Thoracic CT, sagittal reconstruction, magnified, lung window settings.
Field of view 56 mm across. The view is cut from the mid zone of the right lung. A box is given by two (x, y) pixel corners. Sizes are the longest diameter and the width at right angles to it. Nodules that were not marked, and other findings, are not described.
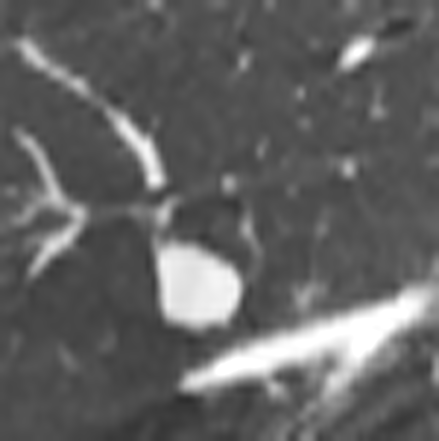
On this image: A solid pulmonary nodule is seen in the right mid zone; it measures about 12 x 11 mm on this plane. It is dense throughout, with no ground-glass part. Location on the image: (159, 245)-(242, 322).
IMPRESSION: 12 mm solid pulmonary nodule in the right mid zone.